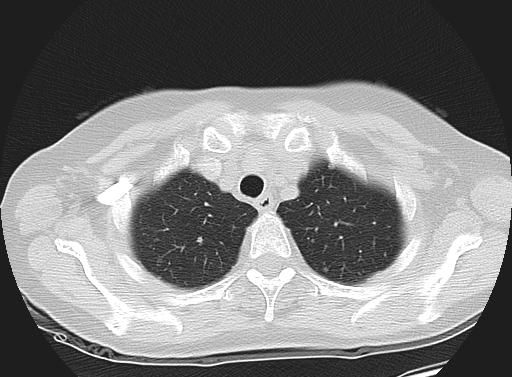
CT of the lungs, series of six axial images, cranial to caudal, lung window settings.
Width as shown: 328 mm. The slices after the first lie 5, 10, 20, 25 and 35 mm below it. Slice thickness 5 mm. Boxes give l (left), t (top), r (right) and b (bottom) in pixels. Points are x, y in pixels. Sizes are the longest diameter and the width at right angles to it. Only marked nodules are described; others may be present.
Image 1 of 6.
Two nodules are seen on this slice. (1) 3 mm nodule in the left upper zone, posterior, peripheral, at (326, 270). (2) Nodule, 5 mm, in the left upper zone, anteriorly, in contact with the chest wall pleura, within l=329, t=164, r=335, b=170.
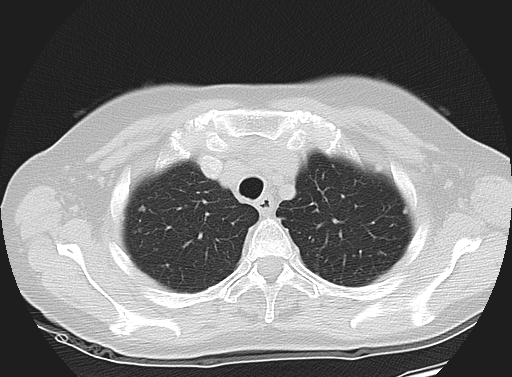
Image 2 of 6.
Two nodules are seen on this slice. (1) 5 mm nodule in the right upper zone, close to the pleura, within l=139, t=205, r=145, b=213. (2) Nodule, 4 mm, in the left upper zone, abutting the pleura, at (405, 211).
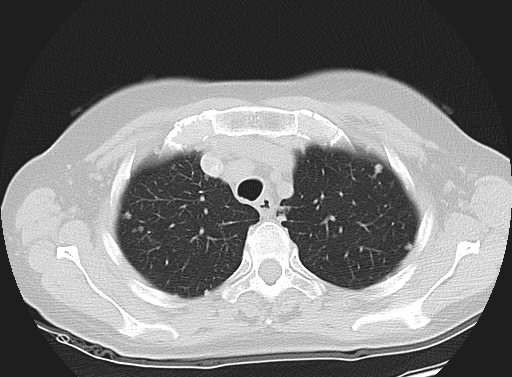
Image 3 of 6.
This slice shows at least six nodules. (1) Nodule, 6 mm, in the upper zone of the right lung, close to the pleura, within l=125, t=211, r=132, b=220. (2) 4 mm irregular nodule or cluster of touching nodules in the upper zone of the right lung, within l=132, t=226, r=143, b=232. (3) 3 mm nodule in the right upper zone, posterior, against the costal pleura, at (206, 292). (4) Nodule, 4 mm, in the right upper zone, anteriorly, against the mediastinum or hilum, at (207, 177). (5) 7 by 5 mm nodule in the upper zone of the left lung, anterior, peripheral, within l=374, t=163, r=382, b=172. (6) 5 mm nodule in the upper zone of the left lung, in contact with the chest wall pleura, within l=405, t=243, r=412, b=250.
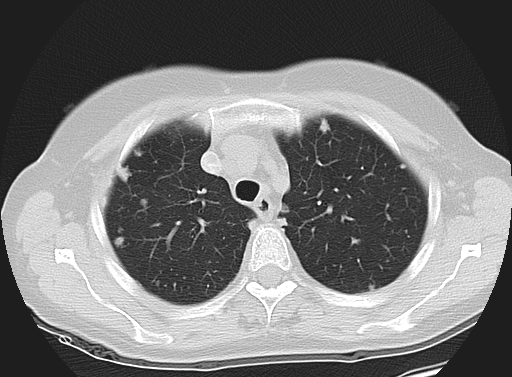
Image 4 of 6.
There are nine pulmonary nodules on this slice. (1) Nodule, 7 mm, in the right upper lung, peripheral, within l=115, t=237, r=124, b=245. (2) 4 mm nodule in the right upper zone, peripheral, at (121, 229). (3) 13 by 9 mm nodule in the right upper zone, anteriorly, abutting the pleura, within l=118, t=164, r=132, b=183. (4) Nodule, 7 mm, in the right upper zone, anterior, against the costal pleura, within l=133, t=148, r=142, b=157. (5) 6 mm nodule in the right upper lung, surrounded by aerated lung, within l=140, t=198, r=147, b=207. (6) 4 mm nodule in the right upper zone, posteriorly, peripheral, at (157, 282). (7) 9 by 6 mm nodule in the left upper lung, anterior, subpleural, within l=321, t=118, r=329, b=131. (8) 4 mm nodule in the left upper zone, posterior, against the costal pleura, at (371, 287). (9) 4 mm nodule in the left upper lung, anteriorly, abutting the pleura, at (403, 167).
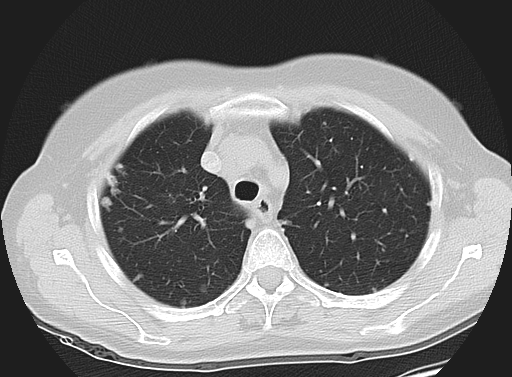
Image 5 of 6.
There are ten pulmonary nodules on this slice. (1) Nodule, 7 mm, in the right upper lung, in contact with the chest wall pleura, within l=101, t=197, r=111, b=206. (2) 13 by 7 mm nodule in the upper zone of the right lung, abutting the pleura, within l=109, t=175, r=120, b=195. (3) Nodule, 6 mm, in the upper zone of the right lung, anteriorly, within l=116, t=164, r=123, b=171. (4) 4 by 2 mm nodule in the right upper zone, close to the pleura, at (120, 230). (5) 7 by 4 mm nodule in the right upper lung, posteriorly, within l=133, t=273, r=142, b=281. (6) 5 mm nodule in the upper zone of the right lung, posterior, at (183, 302). (7) 3 mm nodule in the left upper zone, anterior, at (325, 123). (8) 4 mm nodule in the left upper lung, posterior, abutting the mediastinal or hilar structures, at (326, 285). (9) Nodule, 4 mm, in the left upper zone, posterior, at (374, 290). (10) Nodule, 3 mm, in the left upper lung, at (428, 204).
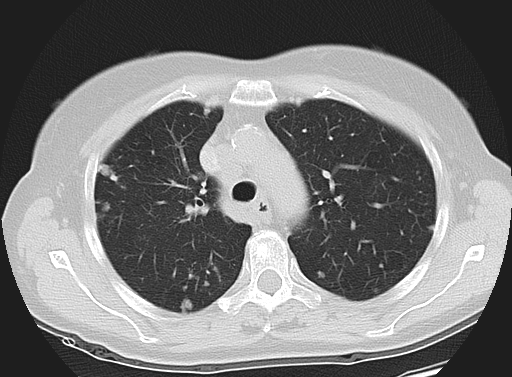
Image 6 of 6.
Eight nodules are seen on this slice. (1) 10 by 8 mm nodule in the upper zone of the right lung, in contact with the chest wall pleura, within l=99, t=165, r=112, b=177. (2) Nodule, 6 mm, in the right upper zone, against the costal pleura, within l=101, t=203, r=110, b=211. (3) Nodule, 4 mm, in the right upper zone, posterior, at (185, 288). (4) 9 mm nodule in the right upper zone, posteriorly, peripheral, within l=180, t=300, r=193, b=311. (5) 4 mm nodule in the right upper zone, posteriorly, away from the chest wall, at (191, 276). (6) 4 mm nodule in the right upper zone, posteriorly, at (206, 284). (7) 4 mm nodule in the upper zone of the left lung, posterior, within l=378, t=264, r=384, b=267. (8) 4 mm nodule in the left upper zone, in contact with the chest wall pleura, within l=428, t=224, r=434, b=230.
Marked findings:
Multiple pulmonary nodules in both lungs.